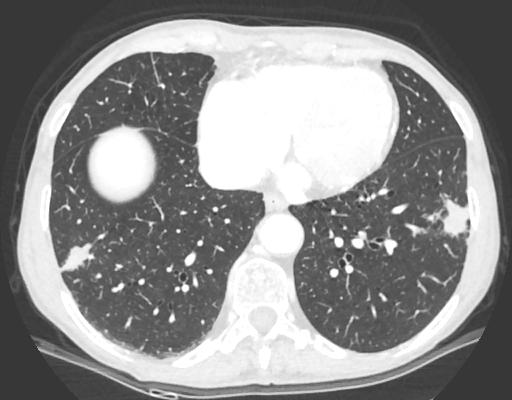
Thoracic CT, axial slice through the lower lungs, lung window.
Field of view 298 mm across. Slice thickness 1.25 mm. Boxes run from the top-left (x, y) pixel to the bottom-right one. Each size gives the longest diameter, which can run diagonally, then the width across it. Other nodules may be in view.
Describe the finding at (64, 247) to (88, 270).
Solid lung nodule in the right lower lung, about 1.8 x 1.1 cm.
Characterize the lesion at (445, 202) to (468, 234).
Solid lung nodule in the left lower zone, about 2.0 x 1.6 cm.